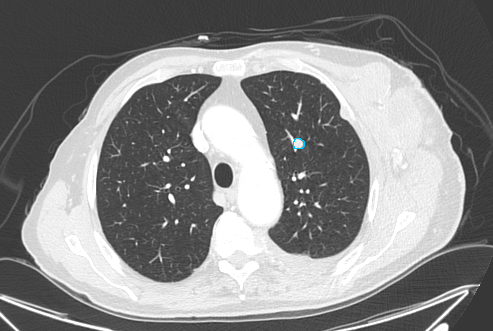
CT of the chest, contrast-enhanced, axial image, lung window settings.
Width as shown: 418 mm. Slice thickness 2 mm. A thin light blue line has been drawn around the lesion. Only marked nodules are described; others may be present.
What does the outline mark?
This slice shows a rounded solid pulmonary nodule of about 0.8 x 0.8 cm in the left upper lobe, surrounded by aerated lung.
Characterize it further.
It is dense throughout, with no ground-glass part.